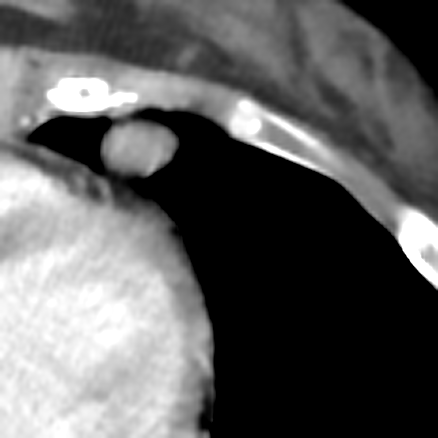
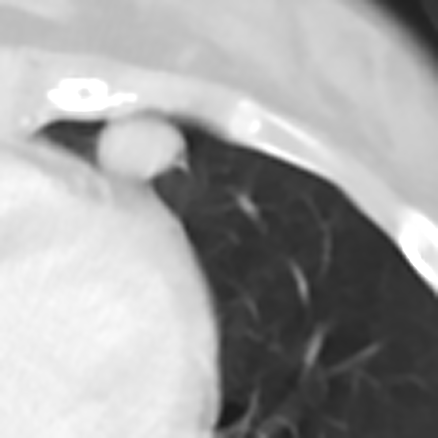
CT of the chest, enlarged axial slice, mediastinal window, then lung window.
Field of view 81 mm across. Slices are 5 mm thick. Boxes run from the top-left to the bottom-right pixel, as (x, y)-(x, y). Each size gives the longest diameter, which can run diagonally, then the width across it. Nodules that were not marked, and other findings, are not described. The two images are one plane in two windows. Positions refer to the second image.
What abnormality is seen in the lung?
This slice shows an ovoid solid nodule of about 1.7 x 1.2 cm in the lung.
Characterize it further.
It is of uniform soft-tissue density and hides the vessels within it.
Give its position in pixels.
It lies within (94, 121)-(184, 184).